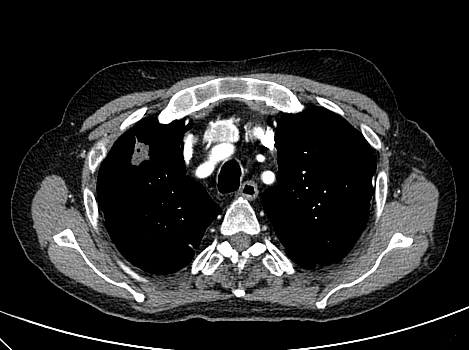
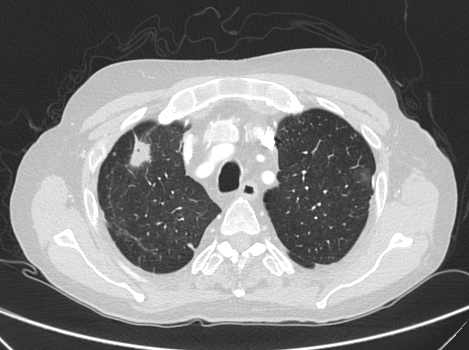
Thoracic CT, contrast-enhanced, axial slice, mediastinal window, then lung window.
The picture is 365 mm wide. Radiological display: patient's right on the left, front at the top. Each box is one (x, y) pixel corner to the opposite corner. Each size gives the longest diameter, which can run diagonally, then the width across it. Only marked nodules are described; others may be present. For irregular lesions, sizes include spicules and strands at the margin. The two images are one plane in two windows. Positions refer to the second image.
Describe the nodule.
There is a lobulated or irregular solid pulmonary nodule in the right upper lobe, anterior, subpleural, measuring about 26 x 16 mm.
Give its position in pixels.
It lies within (131, 134) to (151, 167).